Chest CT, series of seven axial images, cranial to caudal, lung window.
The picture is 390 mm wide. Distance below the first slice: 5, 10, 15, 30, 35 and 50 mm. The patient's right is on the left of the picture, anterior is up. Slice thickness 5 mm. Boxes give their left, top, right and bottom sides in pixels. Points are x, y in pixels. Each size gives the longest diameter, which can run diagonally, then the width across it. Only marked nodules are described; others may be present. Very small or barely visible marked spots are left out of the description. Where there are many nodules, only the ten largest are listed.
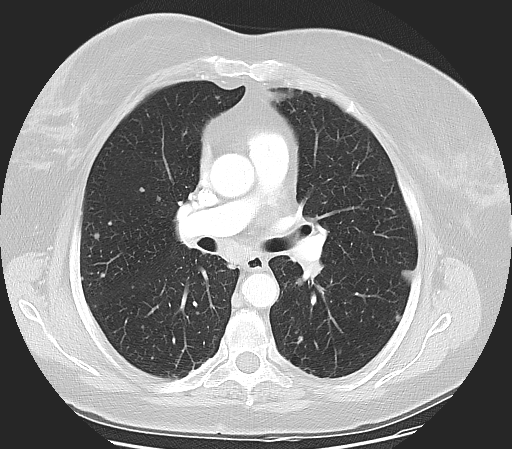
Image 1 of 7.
Six nodules are seen on this slice. (1) Nodule, 5 mm, in the right mid lung, at (97, 236). (2) 5 mm nodule in the mid zone of the right lung, at (103, 275). (3) Nodule, 5 x 3 mm, in the right mid lung, away from the chest wall, at (110, 223). (4) 5 mm nodule in the right mid zone, away from the chest wall, at (142, 190). (5) 6 x 4 mm nodule in the mid zone of the right lung, surrounded by aerated lung, at (159, 199). (6) Nodule, 5 mm, in the left mid lung, posterior, in contact with the chest wall pleura, at (398, 318).
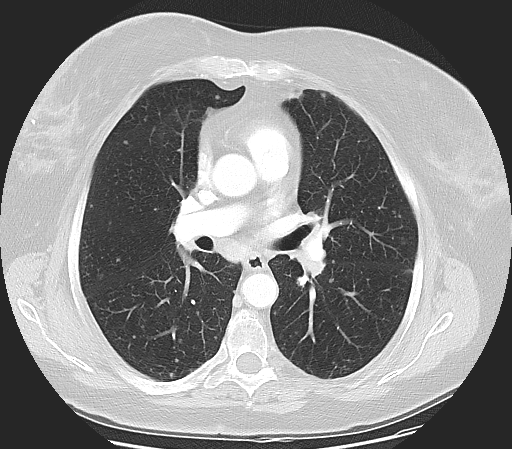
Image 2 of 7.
Numerous pulmonary nodules are seen on this slice. (1) 4 mm nodule in the mid zone of the right lung, at (118, 260). (2) Nodule, 5 x 3 mm, in the right mid lung, anterior, at (125, 143). (3) Nodule, 4 x 2 mm, in the right mid lung, posterior, away from the chest wall, at (134, 337). (4) 4 mm nodule in the mid zone of the right lung, posterior, at (172, 375). (5) Nodule, 3 mm, in the right mid lung, posterior, at (177, 360). (6) 3 mm nodule in the right mid zone, posterior, at (180, 342). (7) 3 mm nodule in the right mid zone, posterior, at (216, 338). (8) Nodule, 4 mm, in the right mid lung, anterior, subpleural, at (218, 97). (9) 4 mm nodule in the left mid zone, anteriorly, at (324, 94). (10) Nodule, 4 mm, in the left mid zone, surrounded by aerated lung, at (331, 281).
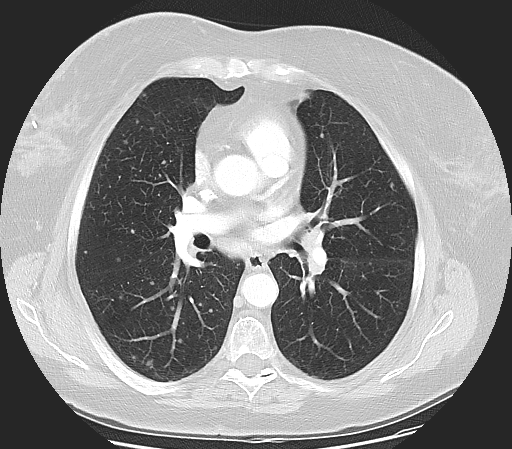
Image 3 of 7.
This slice shows many nodules. (1) Nodule, 4 mm, in the right mid zone, away from the chest wall, at (119, 260). (2) 4 mm nodule in the right mid lung, anterior, at (126, 142). (3) Nodule, 4 mm, in the right mid lung, anteriorly, close to the pleura, at (137, 121). (4) Irregular nodule or cluster of touching nodules, 5 mm, in the right mid lung, posteriorly, close to the pleura, within left=146, top=361, right=153, bottom=368. (5) 4 mm nodule in the mid zone of the right lung, away from the chest wall, at (152, 283). (6) 4 mm nodule in the mid zone of the right lung, anterior, away from the chest wall, at (164, 162). (7) 5 mm nodule in the right mid zone, posterior, surrounded by aerated lung, at (172, 308). (8) Nodule, 4 mm, in the mid zone of the right lung, posterior, surrounded by aerated lung, at (180, 340). (9) Nodule, 5 mm, in the right mid lung, posteriorly, away from the chest wall, at (211, 311). (10) 4 mm nodule in the left mid zone, anterior, away from the chest wall, at (322, 136).
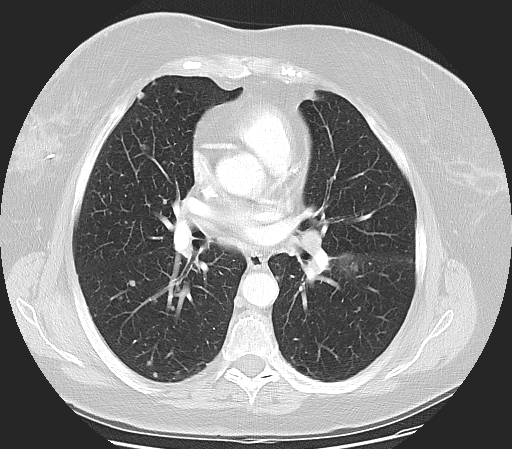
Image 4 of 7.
This slice shows at least four nodules. (1) 4 mm nodule in the right mid lung, at (132, 283). (2) 6 x 4 mm nodule in the right mid zone, anteriorly, in contact with the chest wall pleura, at (142, 95). (3) Nodule, 4 mm, in the mid zone of the right lung, posteriorly, at (149, 363). (4) Nodule, 4 mm, in the mid zone of the right lung, posterior, close to the pleura, at (155, 374).
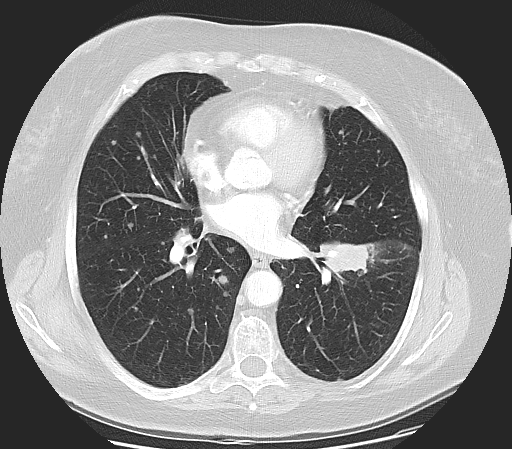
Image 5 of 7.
Numerous pulmonary lesions are seen on this slice. (1) Nodule, 4 mm, in the right lung, anterior, at (114, 143). (2) Nodule, 4 mm, in the right mid lung, away from the chest wall, at (131, 225). (3) Nodule, 4 mm, in the mid zone of the right lung, anteriorly, surrounded by aerated lung, at (138, 134). (4) Nodule, 5 mm, in the right lung, posterior, away from the chest wall, within left=188, top=309, right=194, bottom=315. (5) Nodule, 4 mm, in the right lung, posteriorly, surrounded by aerated lung, at (217, 307). (6) Nodule, 7 mm, in the right lung, surrounded by aerated lung, within left=219, top=276, right=226, bottom=284. (7) Nodule, 5 mm, in the right lung, within left=223, top=292, right=229, bottom=297. (8) Nodule, 6 mm, in the right lung, within left=227, top=247, right=233, bottom=253. (9) Nodule, 4 mm, in the left lung, anterior, away from the chest wall, at (341, 132). (10) Solid mass, 38 x 30 mm, in the left lung, within left=321, top=243, right=368, bottom=273.
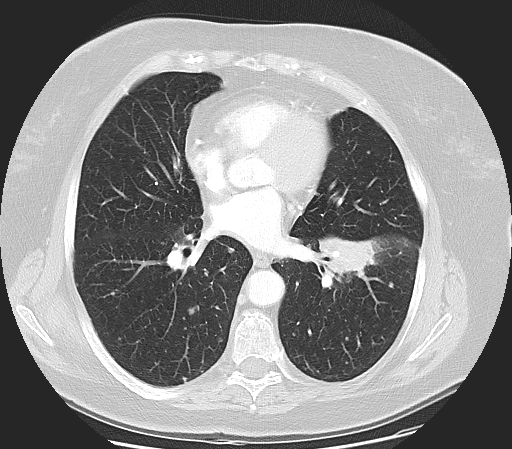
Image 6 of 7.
Ten lesions are seen on this slice. (1) Nodule, 4 mm, in the right lung, surrounded by aerated lung, at (113, 293). (2) Nodule, 3 mm, in the right lung, at (163, 243). (3) Nodule, 4 mm, in the right lung, posterior, at (184, 379). (4) Nodule, 6 mm, in the right lung, posterior, surrounded by aerated lung, within left=188, top=309, right=195, bottom=315. (5) 5 mm nodule in the right lung, within left=229, top=249, right=235, bottom=253. (6) Solid mass, 44 x 32 mm, in the left lung, within left=320, top=236, right=374, bottom=275. (7) Nodule, 3 mm, in the left lung, posteriorly, surrounded by aerated lung, at (347, 339). (8) Nodule, 3 mm, in the left lung, posteriorly, at (347, 363). (9) 2 mm nodule in the left lung, anteriorly, surrounded by aerated lung, at (369, 152). (10) Nodule, 5 mm, in the left lung, at (391, 284).
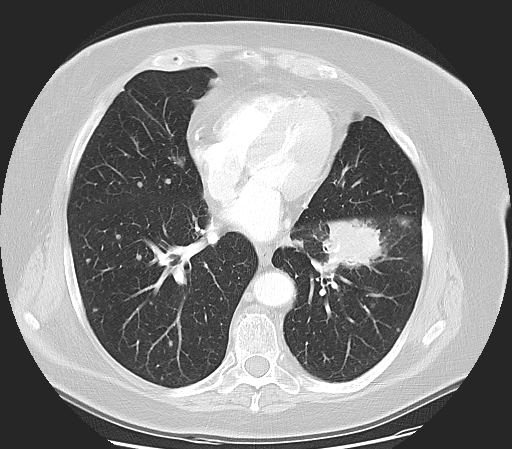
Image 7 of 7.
There are ten pulmonary lesions on this slice. (1) 4 mm nodule in the right lower lung, close to the pleura, at (88, 260). (2) 4 mm nodule in the lower zone of the right lung, posteriorly, peripheral, at (94, 310). (3) 5 mm nodule in the right lower zone, away from the chest wall, at (118, 237). (4) Nodule, 4 mm, in the lower zone of the right lung, surrounded by aerated lung, at (139, 258). (5) 5 mm nodule in the right lower zone, surrounded by aerated lung, at (140, 184). (6) 5 mm nodule in the right lower zone, away from the chest wall, at (168, 181). (7) 5 mm nodule in the right lower zone, posteriorly, away from the chest wall, at (171, 343). (8) 52 x 45 mm solid mass in the left lung, within left=325, top=219, right=381, bottom=271. (9) Nodule, 3 mm, in the left lower zone, posterior, in contact with the chest wall pleura, at (398, 330). (10) 11 x 9 mm nodule in the left lung, subpleural, within left=399, top=217, right=410, bottom=228.
IMPRESSION: Multiple pulmonary lesions in both lungs.